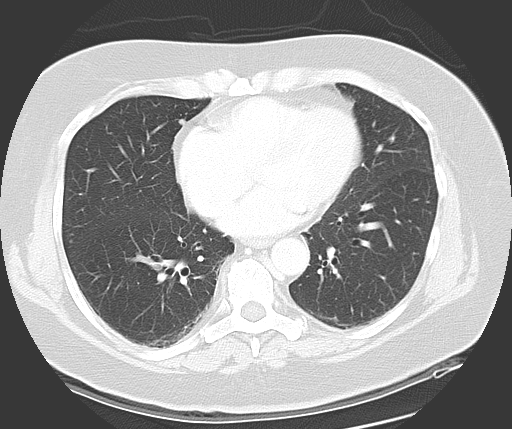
CT of the chest with intravenous contrast, axial image at the level of the lower lung zones, lung window.
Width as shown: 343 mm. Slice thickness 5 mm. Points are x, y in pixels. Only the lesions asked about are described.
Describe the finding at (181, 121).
Nodule in the right lower zone, anterior, about 0.5 x 0.4 cm.